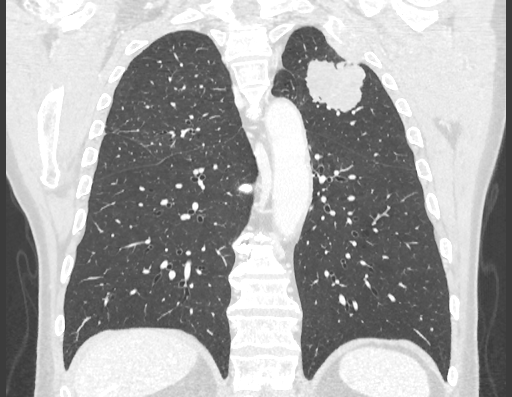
Chest CT, coronal reformatted image, lung window settings.
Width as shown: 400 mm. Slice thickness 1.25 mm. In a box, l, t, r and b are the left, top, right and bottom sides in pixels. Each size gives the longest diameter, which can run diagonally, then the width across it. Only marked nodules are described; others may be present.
FINDINGS: Solid mass in the upper zone of the left lung, about 4.8 x 4.3 cm. Location on the image: l=306, t=60, r=364, b=110.
Conclusion: Upper zone of the left lung: solid mass, 4.8 cm. A lung mass over 3 cm is treated as cancer until proven otherwise and usually needs PET/CT and tissue sampling.